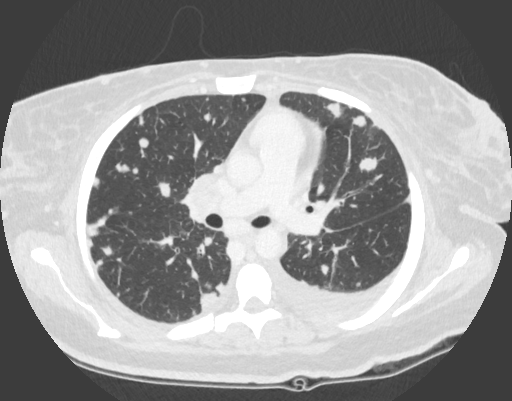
Chest CT, series of seven axial images, cranial to caudal, lung window settings.
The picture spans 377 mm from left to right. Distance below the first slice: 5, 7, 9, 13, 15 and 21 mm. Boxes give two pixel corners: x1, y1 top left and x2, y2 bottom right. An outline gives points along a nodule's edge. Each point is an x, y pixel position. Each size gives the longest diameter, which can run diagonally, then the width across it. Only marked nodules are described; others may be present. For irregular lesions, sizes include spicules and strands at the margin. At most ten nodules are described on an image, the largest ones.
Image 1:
This slice shows many nodules. (1) Irregular nodule or cluster of touching nodules, 28 x 11 mm, in the right mid zone, in contact with the chest wall pleura, outline 108,216 105,215 96,223 88,225 86,239 90,249 93,247 91,239 98,235 98,228 103,227 105,225 106,221 109,218. (2) 10 x 6 mm nodule in the right mid zone, against the costal pleura, within x1=93 y1=177 x2=101 y2=190. (3) Irregular nodule or cluster of touching nodules, 14 x 8 mm, in the right mid lung, within x1=123 y1=164 x2=139 y2=174. (4) Nodule, 10 x 9 mm, in the mid zone of the right lung, anteriorly, within x1=139 y1=138 x2=151 y2=149. (5) Nodule, 12 x 7 mm, in the right mid lung, within x1=159 y1=183 x2=170 y2=197. (6) Cluster of touching nodules or irregular nodule, 27 x 15 mm, in the right mid zone, posteriorly, within x1=200 y1=282 x2=224 y2=312. (7) Nodule, 9 x 7 mm, in the left mid zone, posterior, within x1=321 y1=265 x2=330 y2=276. (8) 13 x 9 mm solid nodule in the left mid lung, anteriorly, within x1=327 y1=103 x2=341 y2=117. (9) Solid nodule, 12 x 10 mm, in the mid zone of the left lung, anteriorly, within x1=352 y1=115 x2=367 y2=130. (10) 14 x 11 mm nodule in the left mid zone, surrounded by aerated lung, within x1=361 y1=158 x2=376 y2=172.
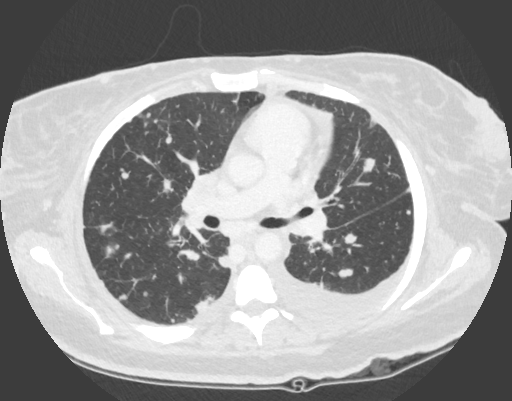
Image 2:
This slice shows many nodules. (1) Irregular nodule or cluster of touching nodules, 16 x 8 mm, in the mid zone of the right lung, within x1=100 y1=219 x2=112 y2=238. (2) 14 x 9 mm cluster of touching nodules or irregular nodule in the mid zone of the right lung, within x1=105 y1=244 x2=120 y2=257. (3) 12 x 7 mm cluster of touching nodules or irregular nodule in the right mid lung, posteriorly, against the costal pleura, within x1=118 y1=292 x2=133 y2=300. (4) 11 x 7 mm nodule in the mid zone of the right lung, within x1=163 y1=179 x2=172 y2=191. (5) 19 x 8 mm solid nodule in the right mid lung, posterior, outline 214,295 212,298 207,297 203,302 195,306 194,309 198,311 197,313 214,300. (6) Nodule, 11 x 10 mm, in the mid zone of the right lung, posteriorly, abutting the mediastinal or hilar structures, within x1=219 y1=256 x2=230 y2=270. (7) Nodule, 9 x 5 mm, in the left mid zone, posterior, within x1=322 y1=244 x2=333 y2=251. (8) 11 x 7 mm nodule in the mid zone of the left lung, posterior, within x1=338 y1=269 x2=352 y2=277. (9) 8 x 6 mm nodule in the left mid lung, posteriorly, within x1=345 y1=234 x2=355 y2=244. (10) Nodule, 13 x 8 mm, in the mid zone of the left lung, within x1=364 y1=159 x2=375 y2=173.
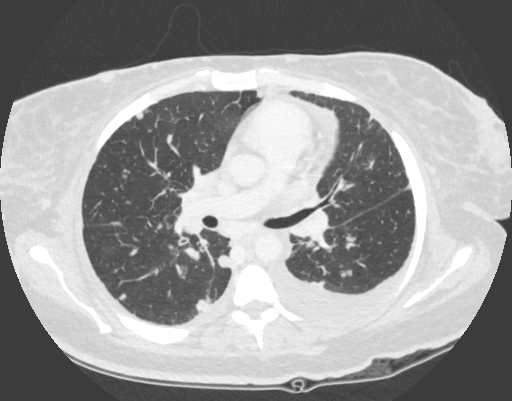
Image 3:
There are eight pulmonary nodules on this slice. (1) 6 x 4 mm nodule in the mid zone of the right lung, posteriorly, at (123, 297). (2) Nodule, 4 mm, in the right mid zone, at (124, 176). (3) Nodule, 7 x 5 mm, in the right mid zone, anteriorly, within x1=137 y1=111 x2=144 y2=119. (4) 14 x 8 mm solid nodule in the mid zone of the right lung, posterior, within x1=194 y1=299 x2=211 y2=310. (5) 9 mm nodule in the mid zone of the right lung, posterior, abutting the mediastinal or hilar structures, within x1=219 y1=256 x2=229 y2=267. (6) 6 mm nodule, anteriorly, within x1=256 y1=91 x2=263 y2=98. (7) Nodule, 10 x 7 mm, in the left mid zone, posterior, within x1=340 y1=269 x2=352 y2=277. (8) Nodule, 7 x 4 mm, in the left mid lung, posterior, within x1=346 y1=236 x2=354 y2=242.
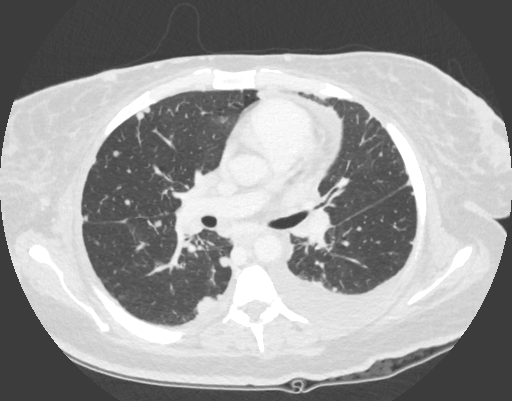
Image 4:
There are 11 pulmonary nodules on this slice. (1) 5 x 3 mm nodule in the mid zone of the right lung, at (86, 219). (2) 6 mm nodule in the right mid lung, anteriorly, peripheral, within x1=113 y1=150 x2=120 y2=158. (3) 6 x 4 mm nodule in the right mid lung, surrounded by aerated lung, within x1=124 y1=199 x2=130 y2=206. (4) Nodule, 4 mm, in the right mid zone, at (129, 171). (5) Nodule, 13 x 8 mm, in the right mid lung, anteriorly, within x1=137 y1=107 x2=150 y2=121. (6) 6 mm nodule in the mid zone of the right lung, away from the chest wall, within x1=154 y1=220 x2=162 y2=228. (7) Solid nodule, 24 x 11 mm, in the mid zone of the right lung, posterior, within x1=195 y1=293 x2=221 y2=315. (8) 9 mm nodule in the right mid lung, posteriorly, abutting the mediastinal or hilar structures, within x1=220 y1=257 x2=229 y2=267. (9) Nodule, 5 mm, in the left mid zone, posteriorly, at (335, 291). (10) 4 mm nodule in the left mid zone, away from the chest wall, at (359, 229).
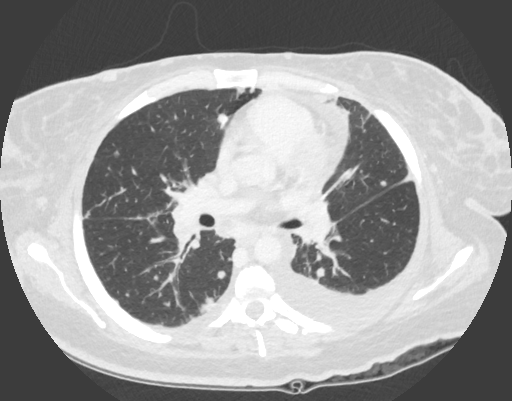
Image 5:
There are nine pulmonary nodules on this slice. (1) 5 mm nodule in the right mid zone, anteriorly, within x1=113 y1=151 x2=119 y2=156. (2) Nodule, 3 mm, in the right mid lung, posterior, at (125, 294). (3) 5 mm nodule in the right mid zone, posterior, away from the chest wall, at (156, 278). (4) Solid nodule, 15 x 9 mm, in the mid zone of the right lung, posteriorly, within x1=199 y1=296 x2=215 y2=312. (5) Nodule, 7 mm, in the right mid zone, posteriorly, within x1=217 y1=271 x2=227 y2=280. (6) 8 mm lesion in the right mid lung, anteriorly, within x1=219 y1=115 x2=227 y2=125. (7) Lesion, 6 mm, in the mid zone of the right lung, anteriorly, within x1=237 y1=88 x2=244 y2=95. (8) Nodule, 9 mm, in the left mid lung, posterior, within x1=315 y1=267 x2=325 y2=277. (9) Nodule, 5 mm, in the left mid lung, within x1=380 y1=181 x2=386 y2=186.
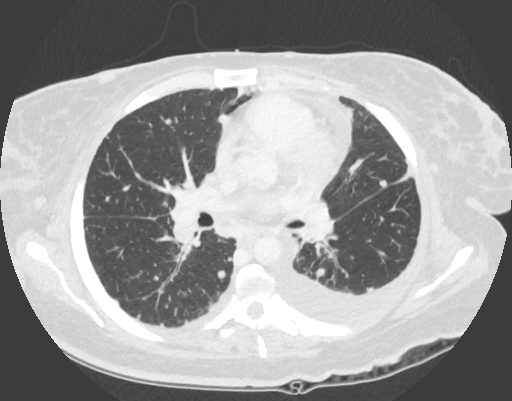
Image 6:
This slice shows nine pulmonary nodules. (1) Nodule, 4 mm, in the mid zone of the right lung, posterior, at (156, 279). (2) Nodule, 5 mm, in the right mid lung, anteriorly, away from the chest wall, within x1=165 y1=119 x2=171 y2=125. (3) Nodule, 6 mm, in the right mid zone, posteriorly, within x1=219 y1=270 x2=225 y2=278. (4) Lesion, 10 x 7 mm, in the right mid zone, anterior, within x1=217 y1=114 x2=229 y2=123. (5) Nodule, 5 mm, in the right mid zone, against the mediastinum or hilum, at (230, 260). (6) 16 x 10 mm lesion in the right mid lung, anterior, within x1=238 y1=86 x2=256 y2=96. (7) 8 x 6 mm nodule in the left mid lung, posterior, within x1=316 y1=268 x2=326 y2=276. (8) 5 x 3 mm nodule in the left lung, posterior, within x1=367 y1=287 x2=373 y2=291. (9) 7 mm nodule in the mid zone of the left lung, surrounded by aerated lung, within x1=380 y1=180 x2=387 y2=188.
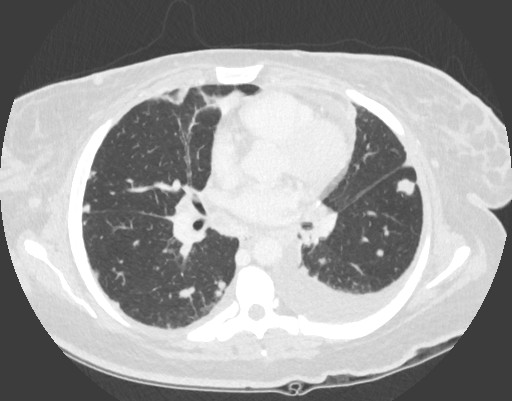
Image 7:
Ten nodules are seen on this slice. (1) Nodule, 6 x 3 mm, in the mid zone of the right lung, at (84, 221). (2) Nodule, 8 x 5 mm, in the right mid zone, abutting the pleura, within x1=83 y1=203 x2=89 y2=213. (3) 7 x 5 mm nodule in the right mid lung, against the costal pleura, within x1=89 y1=171 x2=97 y2=179. (4) Nodule, 11 x 8 mm, in the right mid lung, posteriorly, within x1=181 y1=288 x2=194 y2=300. (5) Nodule, 15 x 9 mm, in the right lung, posteriorly, within x1=213 y1=280 x2=225 y2=300. (6) Lesion, 26 x 16 mm, in the right mid lung, anteriorly, outline 247,94 235,90 227,96 215,97 213,98 213,100 219,107 221,114. (7) 7 mm nodule in the left lung, posteriorly, within x1=319 y1=258 x2=327 y2=266. (8) Nodule, 6 mm, in the left lung, posterior, within x1=377 y1=250 x2=385 y2=257. (9) 11 x 4 mm nodule in the left lung, away from the chest wall, at (387, 229). (10) Nodule, 15 x 14 mm, in the left lung, within x1=398 y1=179 x2=415 y2=196.
Summary: Multiple pulmonary nodules in both lungs.